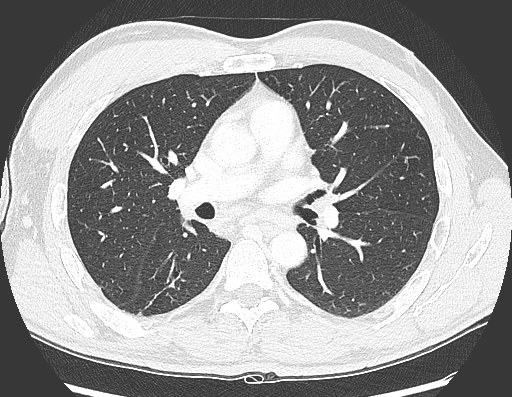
CT of the chest, contrast-enhanced, four axial slices from top to bottom, lung window (level -600, width 1500 HU).
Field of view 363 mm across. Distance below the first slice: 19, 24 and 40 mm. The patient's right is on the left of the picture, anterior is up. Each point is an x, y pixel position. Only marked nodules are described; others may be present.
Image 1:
No nodule is recorded at this level.
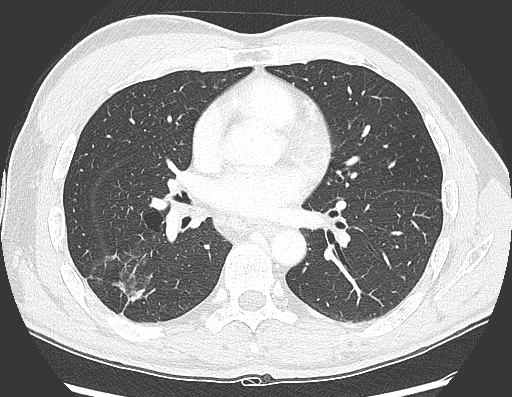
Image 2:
There is a solid lung nodule in the right mid zone, posterior, measuring about 13 x 8 mm. It lies at (137, 295).
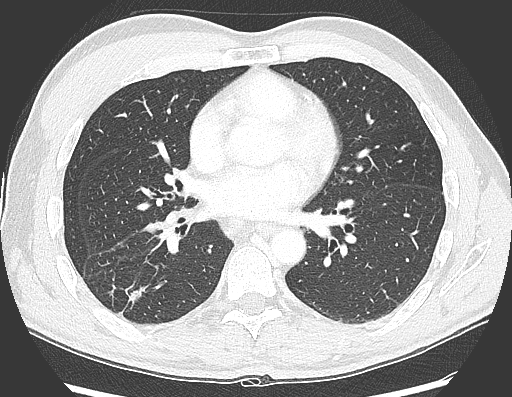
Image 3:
About 18 x 7 mm here. Location on the image: (137, 294).
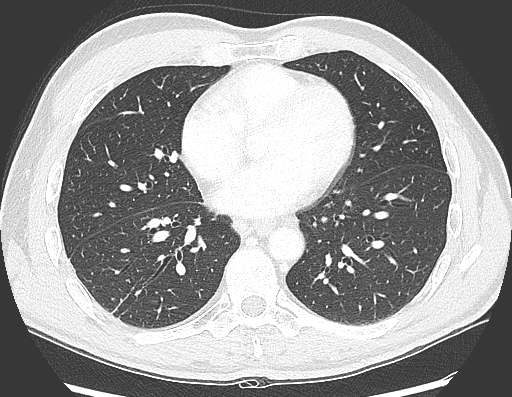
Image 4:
No nodule is marked on this slice.
Conclusion: Solid lung nodule in the mid zone of the right lung, up to 18 mm on these images.